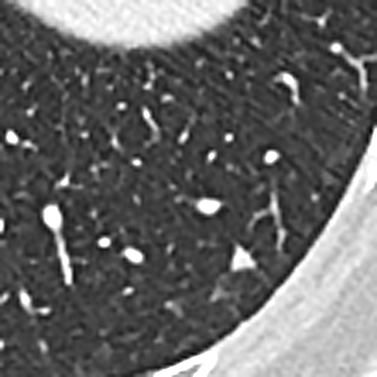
Chest CT, three enlarged axial slices from top to bottom, lung window.
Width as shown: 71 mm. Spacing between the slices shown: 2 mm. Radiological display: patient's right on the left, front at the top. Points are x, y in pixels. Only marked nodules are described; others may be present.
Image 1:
This slice shows a solid nodule of about 0.5 x 0.5 cm in the lung. Location on the image: (241, 260).
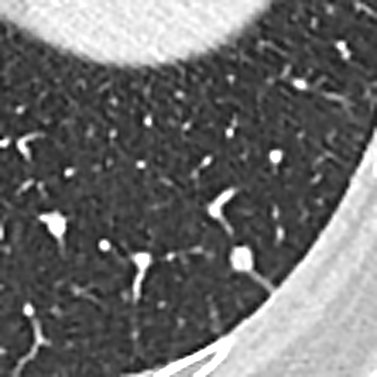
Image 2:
This slice shows a solid nodule of about 0.5 x 0.5 cm in the lung. Position: (244, 261).
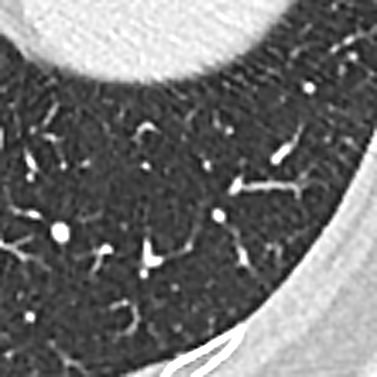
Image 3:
Solid nodule in the lung, about 0.4 x 0.2 cm. It is larger on the slices above. It lies at (244, 255).
Conclusion: Solid nodule in the lung, up to 0.5 cm on these images.